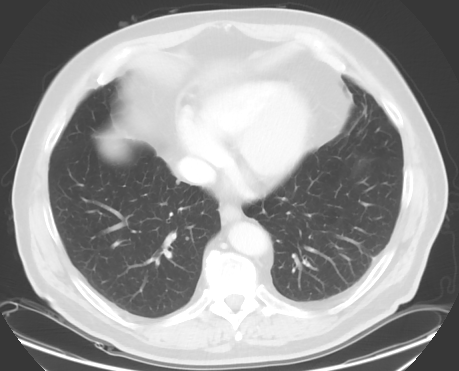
Chest CT, whole-chest slice followed by magnified views.
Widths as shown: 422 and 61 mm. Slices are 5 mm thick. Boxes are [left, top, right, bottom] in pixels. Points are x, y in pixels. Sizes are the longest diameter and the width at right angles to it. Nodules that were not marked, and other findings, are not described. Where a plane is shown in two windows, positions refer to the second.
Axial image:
Two nodules are seen on this slice. (1) 5 mm nodule in the right lung, at (178, 182). (2) 4 mm nodule in the right lung, away from the chest wall, at (187, 239).
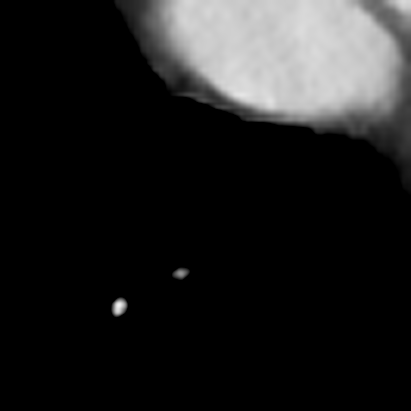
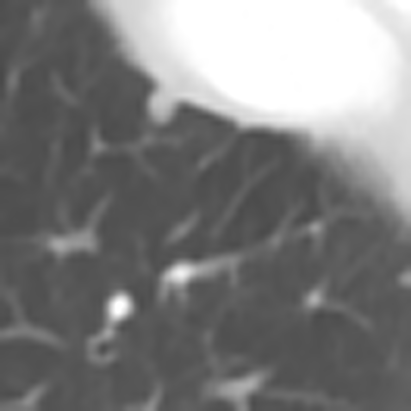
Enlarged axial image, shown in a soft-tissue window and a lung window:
There is a nodule in the lung, measuring about 5 mm. It lies within [150, 94, 179, 123].
Summary: Two nodules are seen on these slices in the right lung.